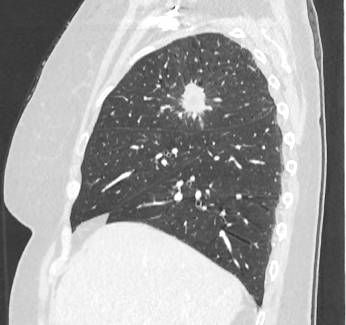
CT of the chest, sagittal reformatted image, lung window settings.
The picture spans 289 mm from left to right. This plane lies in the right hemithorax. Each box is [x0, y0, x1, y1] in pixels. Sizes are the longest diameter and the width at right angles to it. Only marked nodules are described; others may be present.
This plane shows a solid mass of about 27 by 22 mm in the right upper lobe. Location on the image: [183, 85, 210, 111].